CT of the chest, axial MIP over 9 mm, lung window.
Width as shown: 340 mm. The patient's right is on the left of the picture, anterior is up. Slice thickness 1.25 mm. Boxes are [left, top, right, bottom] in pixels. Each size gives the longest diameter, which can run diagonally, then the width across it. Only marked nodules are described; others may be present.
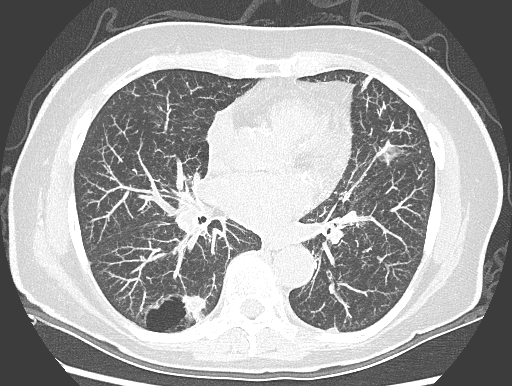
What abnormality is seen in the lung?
Solid lung nodule in the right lung, posteriorly, about 2.0 x 1.4 cm.
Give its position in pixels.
Its bounding box is [182, 294, 205, 322].